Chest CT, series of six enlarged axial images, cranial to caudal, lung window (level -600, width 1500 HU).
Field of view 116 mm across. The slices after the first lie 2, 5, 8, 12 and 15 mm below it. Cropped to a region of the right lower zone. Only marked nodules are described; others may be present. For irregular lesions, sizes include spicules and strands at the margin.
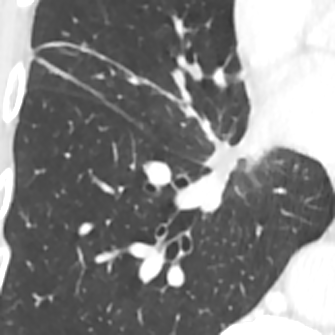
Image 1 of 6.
Solid pulmonary nodule in the right lower lung, about 14 by 14 mm.
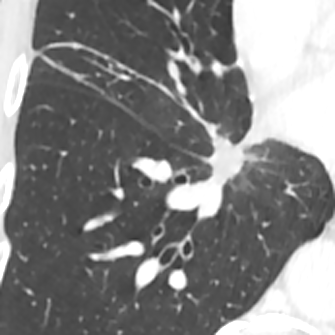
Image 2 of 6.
About 18 by 14 mm here.
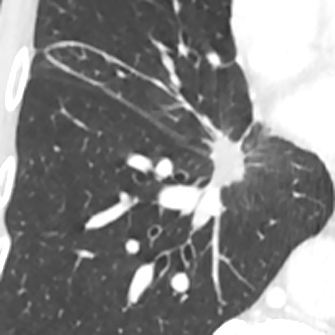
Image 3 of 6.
At this level it is about 18 by 17 mm. It is dense throughout, with no ground-glass part.
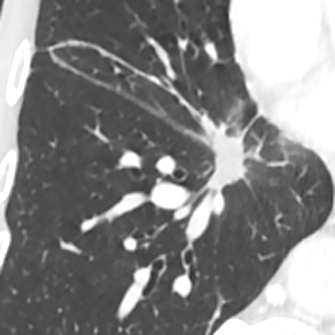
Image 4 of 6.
The pulmonary nodule measures about 20 by 13 mm here.
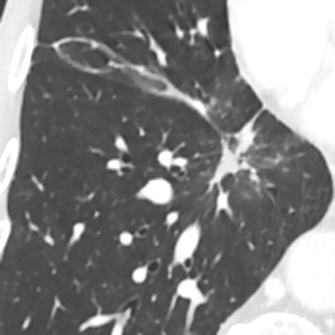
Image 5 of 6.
The pulmonary nodule measures about 12 by 7 mm here.
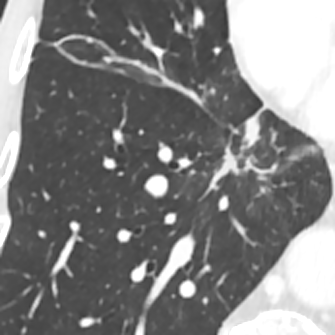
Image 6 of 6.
About 13 by 7 mm here.
IMPRESSION: Solid pulmonary nodule in the lower zone of the right lung, up to 20 mm on these images.